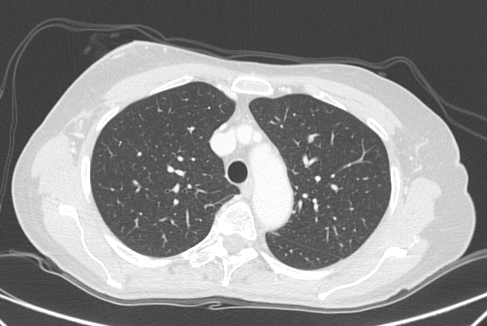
Chest CT, axial slice, lung window (level -600, width 1600 HU).
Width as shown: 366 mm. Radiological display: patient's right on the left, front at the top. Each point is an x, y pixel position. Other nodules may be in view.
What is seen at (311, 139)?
Nodule in the left upper zone, anteriorly, about 6 x 4 mm.